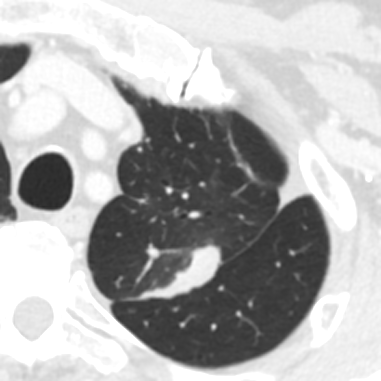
CT of the lungs, five magnified axial slices from top to bottom, lung window settings.
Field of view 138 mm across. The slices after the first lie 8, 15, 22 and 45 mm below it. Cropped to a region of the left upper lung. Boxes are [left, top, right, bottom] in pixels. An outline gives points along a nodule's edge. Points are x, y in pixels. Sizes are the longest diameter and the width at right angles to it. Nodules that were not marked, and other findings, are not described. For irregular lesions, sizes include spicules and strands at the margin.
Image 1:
An irregular nodule or cluster of touching nodules is seen in the left upper lung; it measures about 29 x 11 mm on this slice. It is larger on the slices below. Its edge follows 218,253 212,249 197,253 195,263 186,273 179,275 178,280 169,289 149,294 168,296 201,285 215,271.
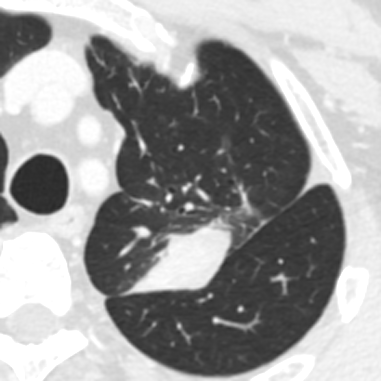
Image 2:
This slice shows a solid lung mass of about 40 x 21 mm in the left upper zone. It is larger on the slices below. Position: [133, 227, 228, 291].
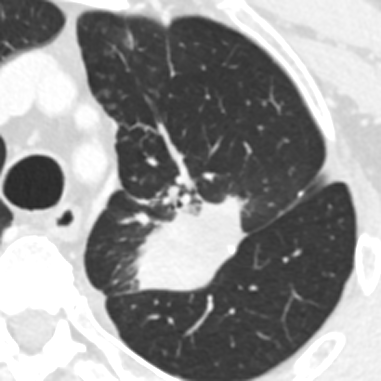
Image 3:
This slice shows a solid lung mass of about 50 x 28 mm in the left upper lung. It lies within [136, 199, 244, 291].
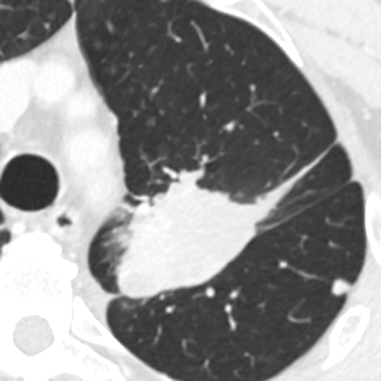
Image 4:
Two lesions are seen on this slice. (1) 69 x 38 mm solid lung mass in the left upper zone, abutting the mediastinal or hilar structures, within [119, 175, 283, 298]. (2) 4 mm solid pulmonary nodule in the left lung, within [336, 283, 346, 292].
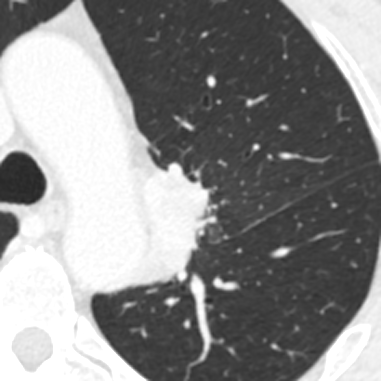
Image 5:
There is an irregular mass or group of merging nodules in the upper zone of the left lung, measuring about 45 x 28 mm. It is larger on the slices above. It lies within [123, 171, 206, 283].
Conclusion: These slices show multiple lesions in the left lung.